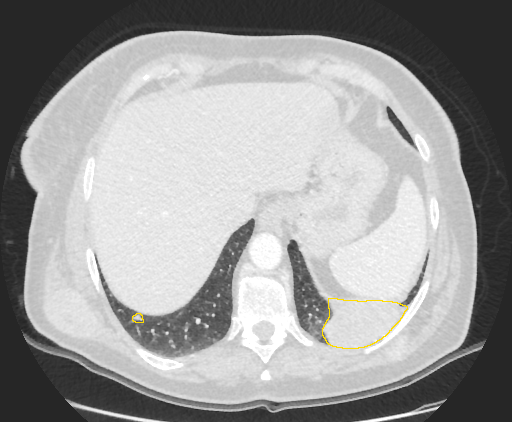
Thoracic CT, axial image, lung window (level -500, width 1500 HU).
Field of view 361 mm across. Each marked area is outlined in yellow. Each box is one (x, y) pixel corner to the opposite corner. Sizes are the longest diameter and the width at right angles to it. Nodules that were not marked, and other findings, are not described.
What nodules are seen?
There are two pulmonary lesions on this slice. (1) Nodule, 7 by 5 mm, in the right basal lung, posterior, within (133, 314) to (142, 321). (2) Solid mass, 62 by 39 mm, in the left basal lung, posteriorly, within (323, 299) to (406, 347).